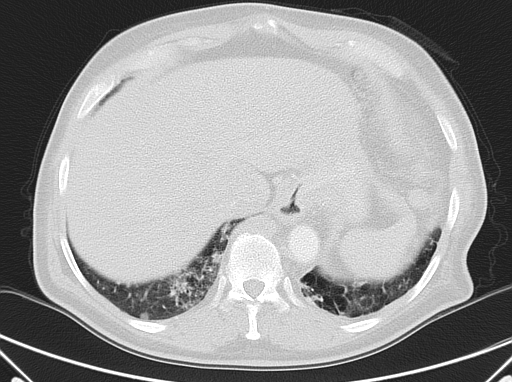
Thoracic CT, contrast-enhanced, transverse slice, lung window (level -450, width 1500 HU).
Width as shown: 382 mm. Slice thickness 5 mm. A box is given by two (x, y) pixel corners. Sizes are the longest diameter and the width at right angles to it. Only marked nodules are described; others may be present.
{"findings": "There are two pulmonary nodules on this slice. (1) 0.7 x 0.6 cm nodule in the right lung, abutting the pleura, within (139, 313)-(147, 319). (2) Nodule, 0.7 x 0.6 cm, in the right lung, within (214, 255)-(220, 264).", "impression": "Two pulmonary nodules in the right lung, the largest 0.7 cm on this slice."}